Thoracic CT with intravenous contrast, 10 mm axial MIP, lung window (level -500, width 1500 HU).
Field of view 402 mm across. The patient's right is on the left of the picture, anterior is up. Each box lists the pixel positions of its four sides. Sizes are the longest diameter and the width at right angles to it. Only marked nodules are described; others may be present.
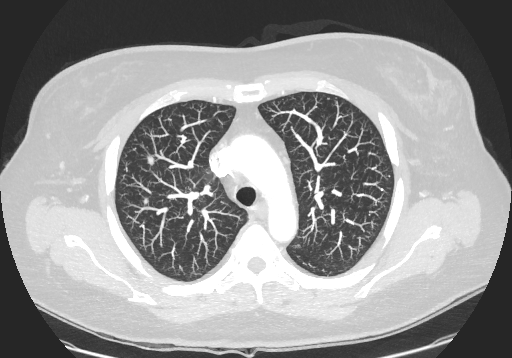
- Findings: There are two pulmonary nodules on this projection. (1) Nodule, 6 mm, in the upper zone of the right lung, within left=143, top=198, right=149, bottom=205. (2) Solid nodule, 8 by 6 mm, in the right upper lobe, within left=148, top=156, right=154, bottom=165.
- Impression: Multiple pulmonary nodules in the right lung, up to 8 mm here.